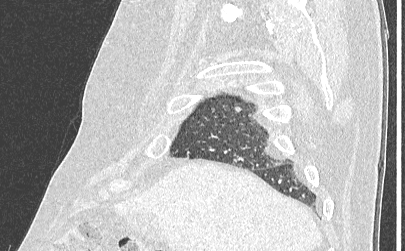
Thoracic CT with intravenous contrast, sagittal reformatted image, lung window.
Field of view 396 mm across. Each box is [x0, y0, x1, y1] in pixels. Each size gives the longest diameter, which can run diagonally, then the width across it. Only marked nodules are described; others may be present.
{"findings": "Solid nodule in the mid lung, about 6 mm.", "appearance": "It is of uniform soft-tissue density and hides the vessels within it.", "position": "[235, 107, 241, 112]."}